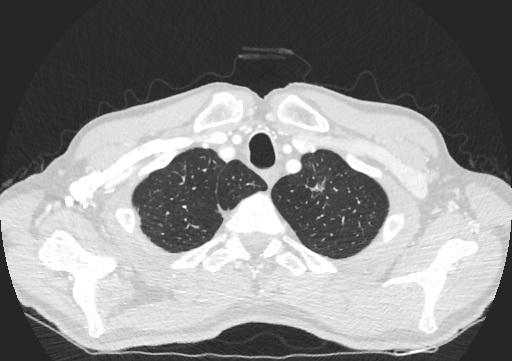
CT of the lungs with intravenous contrast, series of four axial images, cranial to caudal, lung window.
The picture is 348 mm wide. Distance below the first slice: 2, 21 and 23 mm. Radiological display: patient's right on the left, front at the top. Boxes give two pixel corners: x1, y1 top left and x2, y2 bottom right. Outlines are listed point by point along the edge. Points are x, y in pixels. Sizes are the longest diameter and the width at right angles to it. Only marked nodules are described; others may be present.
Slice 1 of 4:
There are two pulmonary nodules on this slice. (1) Lesion, 1.1 x 0.8 cm, in the right upper lobe, outline 218,207 223,220 234,210 223,211. (2) 0.9 x 0.5 cm solid pulmonary nodule in the left upper lobe, within x1=311 y1=183 x2=323 y2=190.
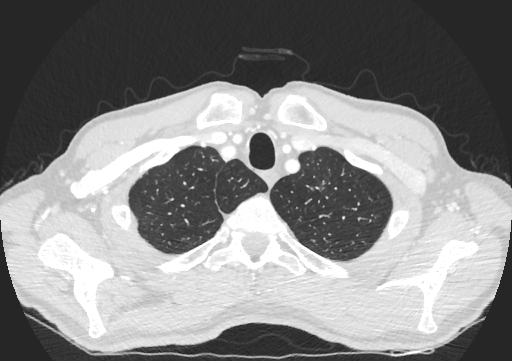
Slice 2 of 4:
This slice shows a lesion of about 0.8 x 0.6 cm in the right upper lobe. This slice passes near its lower edge. Location on the image: x1=219 y1=210 x2=230 y2=220.
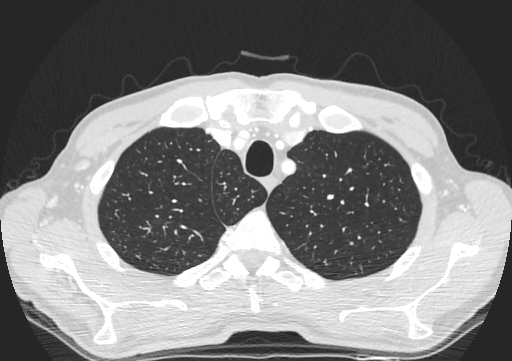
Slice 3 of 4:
No nodule is recorded at this level.
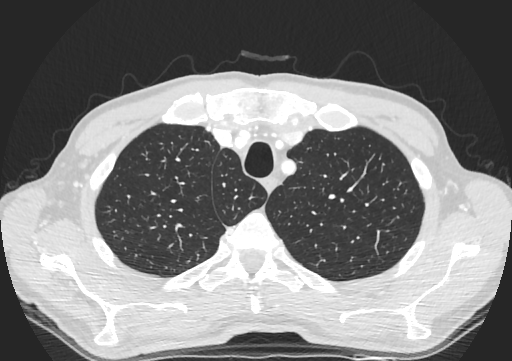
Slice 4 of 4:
No marked nodule on this slice.
Summary: These slices show two nodules, one in each lung.